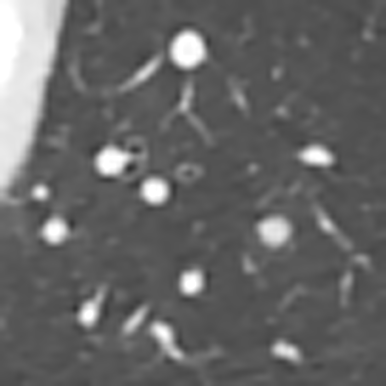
CT of the chest, targeted axial slice, lung window.
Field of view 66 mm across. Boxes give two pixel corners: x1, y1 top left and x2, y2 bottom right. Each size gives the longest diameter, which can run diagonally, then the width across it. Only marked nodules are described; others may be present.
- Findings: This slice shows a solid nodule of about 5 mm in the lung. This slice passes near its upper edge.
- Position: It lies within x1=261 y1=221 x2=288 y2=243.